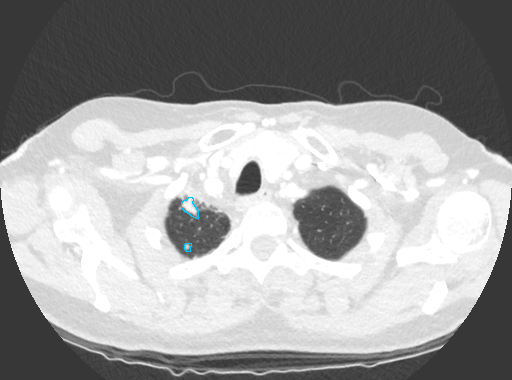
Thoracic CT, contrast-enhanced, axial slice, lung window (level -600, width 1500 HU).
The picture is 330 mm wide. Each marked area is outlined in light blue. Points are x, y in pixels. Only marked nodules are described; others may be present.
This slice shows two pulmonary nodules. (1) Nodule, 4 mm, in the right apical lung, posteriorly, at (187, 246). (2) 14 x 9 mm solid nodule in the apical zone of the right lung, abutting the pleura, at (187, 205).